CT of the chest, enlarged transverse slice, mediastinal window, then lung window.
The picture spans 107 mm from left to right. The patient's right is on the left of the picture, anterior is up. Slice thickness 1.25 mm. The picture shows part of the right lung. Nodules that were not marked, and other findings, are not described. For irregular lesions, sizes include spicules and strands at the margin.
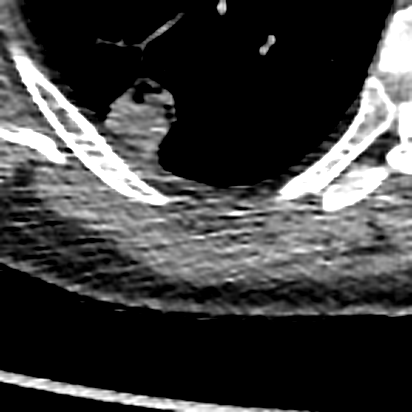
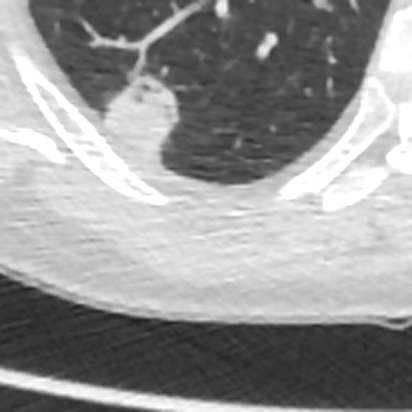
This slice shows a solid pulmonary nodule of about 20 x 19 mm in the right lung, abutting the pleura. It is dense throughout, with no ground-glass part. It is of soft-tissue attenuation, about 40 HU.